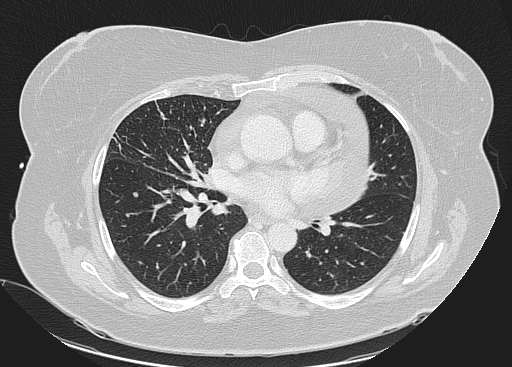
Chest CT with intravenous contrast, axial slice, lung window settings.
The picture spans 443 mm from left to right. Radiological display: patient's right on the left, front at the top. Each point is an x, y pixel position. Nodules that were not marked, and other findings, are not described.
There is a nodule in the right lung, away from the chest wall, measuring about 6 by 4 mm. Location on the image: (135, 194).